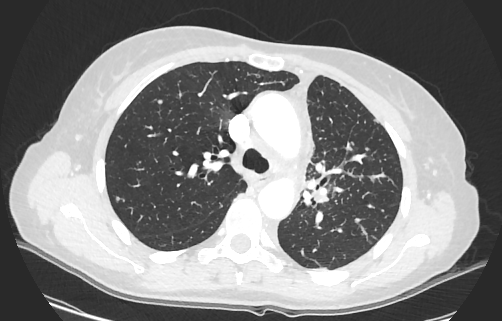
CT of the chest with intravenous contrast, axial slice, lung window.
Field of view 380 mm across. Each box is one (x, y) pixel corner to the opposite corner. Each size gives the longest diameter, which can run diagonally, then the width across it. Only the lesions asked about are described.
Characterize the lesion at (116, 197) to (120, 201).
Nodule in the right upper lung, posteriorly, peripheral, about 4 mm.
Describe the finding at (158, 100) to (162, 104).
Nodule in the right upper lung, anteriorly, about 4 mm.